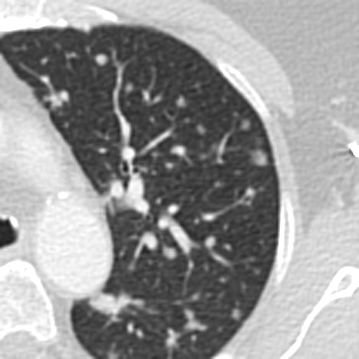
Thoracic CT, series of eight magnified axial images, cranial to caudal, lung window (level -450, width 1500 HU).
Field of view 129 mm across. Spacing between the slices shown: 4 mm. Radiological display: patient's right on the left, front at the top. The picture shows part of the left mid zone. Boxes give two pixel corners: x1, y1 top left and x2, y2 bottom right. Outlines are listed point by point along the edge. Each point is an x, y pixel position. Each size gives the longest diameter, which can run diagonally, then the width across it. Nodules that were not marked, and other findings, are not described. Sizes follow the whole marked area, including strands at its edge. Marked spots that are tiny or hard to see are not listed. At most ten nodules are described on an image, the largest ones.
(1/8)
This slice shows many nodules. (1) 5 mm nodule, within x1=53 y1=95 x2=63 y2=108. (2) Nodule, 4 mm, in the left lung, within x1=97 y1=54 x2=108 y2=65. (3) 20 x 11 mm cluster of touching nodules or irregular nodule in the left lung, outline 91,304 107,315 112,314 112,320 120,323 118,314 122,308 145,303 133,300 126,293 121,293 115,301 105,293 98,302. (4) Nodule, 5 x 3 mm, in the left lung, away from the chest wall, within x1=164 y1=249 x2=176 y2=259. (5) 4 mm nodule in the left lung, within x1=166 y1=338 x2=174 y2=348. (6) Nodule, 4 mm, in the left lung, within x1=178 y1=96 x2=185 y2=108. (7) Nodule, 4 mm, in the left lung, within x1=184 y1=310 x2=195 y2=320. (8) 4 mm nodule in the left lung, away from the chest wall, within x1=208 y1=237 x2=216 y2=249. (9) Nodule, 4 mm, in the left lung, within x1=232 y1=310 x2=240 y2=319. (10) Nodule, 6 mm, in the left mid zone, within x1=254 y1=151 x2=267 y2=166.
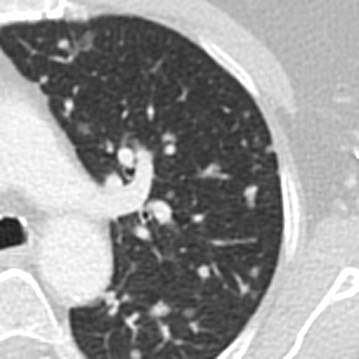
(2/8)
This slice shows at least 11 nodules. (1) Nodule, 3 mm, within x1=41 y1=76 x2=48 y2=84. (2) Irregular nodule or cluster of touching nodules, 14 x 8 mm, in the left lung, close to the pleura, within x1=59 y1=33 x2=96 y2=56. (3) 6 x 4 mm nodule in the left lung, within x1=80 y1=123 x2=93 y2=136. (4) 8 x 5 mm cluster of touching nodules or irregular nodule in the left lung, within x1=106 y1=293 x2=119 y2=315. (5) 8 x 6 mm nodule in the left lung, surrounded by aerated lung, within x1=149 y1=302 x2=170 y2=318. (6) Nodule, 3 mm, in the left lung, within x1=166 y1=191 x2=174 y2=200. (7) Nodule, 4 mm, in the left lung, within x1=184 y1=309 x2=195 y2=318. (8) 6 mm nodule in the left lung, away from the chest wall, within x1=198 y1=267 x2=211 y2=280. (9) 8 x 6 mm irregular nodule or cluster of touching nodules in the left mid lung, within x1=244 y1=187 x2=258 y2=209. (10) Nodule, 4 mm, in the left lung, peripheral, within x1=249 y1=268 x2=259 y2=279.
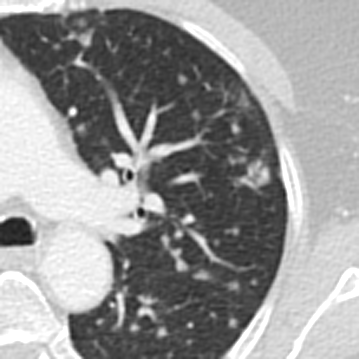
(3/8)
Numerous pulmonary nodules are seen on this slice. (1) 12 x 7 mm cluster of touching nodules or irregular nodule in the left lung, within x1=62 y1=28 x2=93 y2=48. (2) Nodule, 4 mm, in the left lung, within x1=78 y1=124 x2=86 y2=134. (3) 3 mm nodule in the left lung, within x1=180 y1=77 x2=188 y2=84. (4) 6 x 4 mm nodule in the left lung, away from the chest wall, within x1=194 y1=272 x2=211 y2=280. (5) Irregular nodule or cluster of touching nodules, 7 x 4 mm, in the left lung, surrounded by aerated lung, within x1=227 y1=227 x2=240 y2=243. (6) 5 mm solid nodule in the left lung, within x1=229 y1=283 x2=240 y2=292. (7) 5 mm nodule in the left lung, within x1=231 y1=123 x2=242 y2=134. (8) Cluster of touching nodules or irregular nodule, 7 x 4 mm, in the left mid zone, within x1=229 y1=156 x2=247 y2=167. (9) 6 x 4 mm irregular nodule or cluster of touching nodules in the left lung, within x1=240 y1=91 x2=249 y2=105. (10) 10 x 8 mm cluster of touching nodules or irregular nodule in the left mid lung, within x1=248 y1=161 x2=271 y2=186.
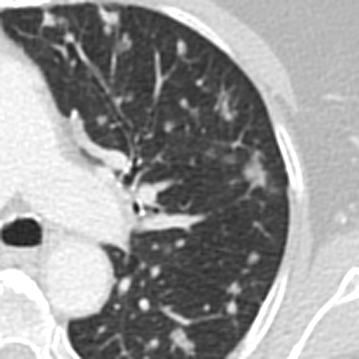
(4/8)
Numerous pulmonary nodules are seen on this slice. (1) Cluster of touching nodules or irregular nodule, 10 x 6 mm, abutting the pleura, within x1=41 y1=13 x2=67 y2=27. (2) Nodule, 5 mm, in the left lung, within x1=64 y1=33 x2=75 y2=44. (3) Cluster of touching nodules or irregular nodule, 11 x 7 mm, in the left lung, against the costal pleura, within x1=99 y1=7 x2=119 y2=36. (4) Nodule, 7 x 4 mm, in the left lung, within x1=123 y1=33 x2=133 y2=51. (5) Nodule, 6 mm, in the left lung, peripheral, within x1=177 y1=40 x2=188 y2=57. (6) Irregular nodule or cluster of touching nodules, 8 x 4 mm, in the left lung, surrounded by aerated lung, within x1=180 y1=99 x2=197 y2=115. (7) Irregular nodule or cluster of touching nodules, 12 x 8 mm, in the left lung, within x1=215 y1=92 x2=237 y2=124. (8) Solid nodule, 5 mm, in the left lung, within x1=227 y1=302 x2=238 y2=315. (9) 6 x 4 mm nodule in the left lung, close to the pleura, within x1=248 y1=253 x2=259 y2=266. (10) Irregular nodule or cluster of touching nodules, 14 x 10 mm, in the left mid zone, within x1=243 y1=151 x2=268 y2=190.
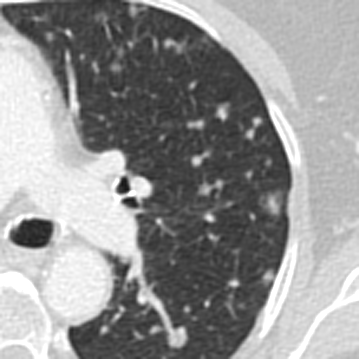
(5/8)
This slice shows many nodules. (1) 6 mm nodule in the left lung, surrounded by aerated lung, within x1=110 y1=60 x2=122 y2=75. (2) 5 mm nodule in the left lung, against the costal pleura, within x1=130 y1=5 x2=138 y2=18. (3) Cluster of touching nodules or irregular nodule, 8 x 4 mm, in the left lung, within x1=165 y1=40 x2=183 y2=53. (4) 9 x 7 mm nodule in the left lung, peripheral, within x1=168 y1=327 x2=188 y2=349. (5) Nodule, 6 x 3 mm, in the left lung, away from the chest wall, within x1=187 y1=121 x2=204 y2=129. (6) Irregular nodule or cluster of touching nodules, 8 x 5 mm, in the left lung, away from the chest wall, within x1=191 y1=151 x2=211 y2=169. (7) Cluster of touching nodules or irregular nodule, 8 x 5 mm, in the left lung, away from the chest wall, within x1=201 y1=180 x2=223 y2=196. (8) Nodule, 7 mm, in the left lung, within x1=215 y1=104 x2=230 y2=122. (9) 8 x 4 mm cluster of touching nodules or irregular nodule in the left lung, close to the pleura, outline 260,118 253,119 252,129 244,135 250,141 254,140 254,131 263,124. (10) 10 x 9 mm nodule in the mid zone of the left lung, within x1=260 y1=191 x2=282 y2=216.
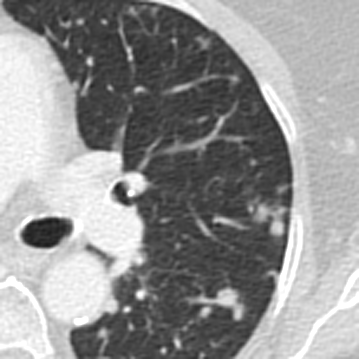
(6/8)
This slice shows at least nine nodules. (1) Nodule, 4 mm, in the left lung, within x1=99 y1=328 x2=108 y2=338. (2) 3 mm nodule in the left lung, within x1=130 y1=8 x2=137 y2=17. (3) Nodule, 6 x 4 mm, in the left lung, against the costal pleura, within x1=195 y1=38 x2=211 y2=49. (4) Solid nodule, 5 x 3 mm, in the left lung, within x1=199 y1=307 x2=211 y2=317. (5) Irregular nodule or cluster of touching nodules, 13 x 8 mm, in the left lung, within x1=220 y1=288 x2=244 y2=320. (6) Nodule, 3 mm, in the left lung, within x1=231 y1=78 x2=237 y2=84. (7) Nodule, 3 mm, in the left lung, within x1=251 y1=161 x2=258 y2=167. (8) Irregular nodule or cluster of touching nodules, 16 x 12 mm, in the mid zone of the left lung, subpleural, within x1=248 y1=203 x2=288 y2=235. (9) 6 x 4 mm irregular nodule or cluster of touching nodules in the left lung, within x1=268 y1=272 x2=280 y2=288.
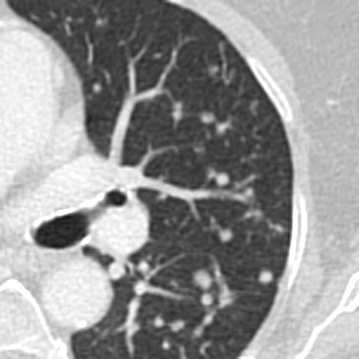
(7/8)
Numerous pulmonary nodules are seen on this slice. (1) 7 x 4 mm nodule in the left lung, away from the chest wall, within x1=173 y1=102 x2=183 y2=121. (2) Nodule, 5 mm, in the left lung, surrounded by aerated lung, within x1=171 y1=321 x2=185 y2=332. (3) Irregular nodule or cluster of touching nodules, 14 x 7 mm, in the left lung, within x1=194 y1=269 x2=214 y2=306. (4) 5 mm nodule in the left lung, surrounded by aerated lung, within x1=202 y1=111 x2=216 y2=123. (5) Cluster of touching nodules or irregular nodule, 8 x 5 mm, in the left lung, away from the chest wall, within x1=208 y1=168 x2=230 y2=188. (6) Nodule, 4 mm, in the left lung, surrounded by aerated lung, within x1=217 y1=124 x2=227 y2=134. (7) Solid nodule, 7 x 4 mm, in the left lung, within x1=220 y1=293 x2=230 y2=308. (8) 5 mm nodule in the left lung, within x1=220 y1=229 x2=233 y2=242. (9) Irregular nodule or cluster of touching nodules, 6 x 4 mm, in the mid zone of the left lung, within x1=247 y1=210 x2=261 y2=221. (10) Nodule, 5 mm, in the left lung, within x1=260 y1=272 x2=273 y2=285.
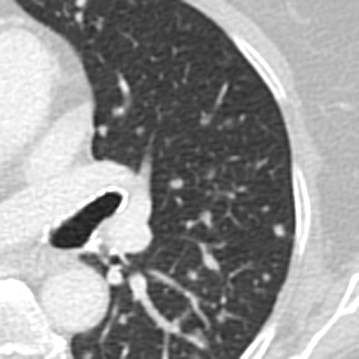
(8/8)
This slice shows many nodules. (1) Nodule, 4 mm, in the left lung, peripheral, within x1=76 y1=12 x2=84 y2=23. (2) 5 mm nodule in the left lung, within x1=98 y1=125 x2=108 y2=137. (3) 4 mm nodule in the left lung, within x1=119 y1=314 x2=127 y2=325. (4) Nodule, 5 mm, in the left lung, within x1=170 y1=180 x2=183 y2=190. (5) Solid nodule, 4 mm, in the left lung, within x1=188 y1=270 x2=197 y2=280. (6) Nodule, 7 x 5 mm, in the left lung, surrounded by aerated lung, within x1=199 y1=210 x2=212 y2=228. (7) Solid nodule, 8 x 5 mm, in the left lung, within x1=205 y1=253 x2=221 y2=272. (8) Nodule, 5 mm, in the left lung, within x1=217 y1=312 x2=226 y2=324. (9) Nodule, 4 mm, in the left lung, within x1=262 y1=274 x2=271 y2=282. (10) 6 mm nodule in the left mid zone, within x1=274 y1=224 x2=286 y2=238.
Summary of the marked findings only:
These slices show multiple nodules.